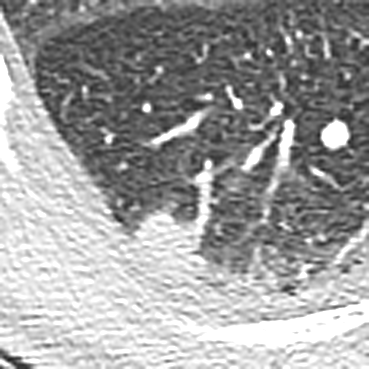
Thoracic CT, enlarged axial slice, lung window settings.
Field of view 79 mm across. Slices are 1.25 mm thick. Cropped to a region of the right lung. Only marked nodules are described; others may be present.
On this image: This slice shows a solid nodule of about 16 by 10 mm in the right lung, abutting the pleura. It is dense throughout, with no ground-glass part.
Impression: Right lung: solid nodule, 16 mm.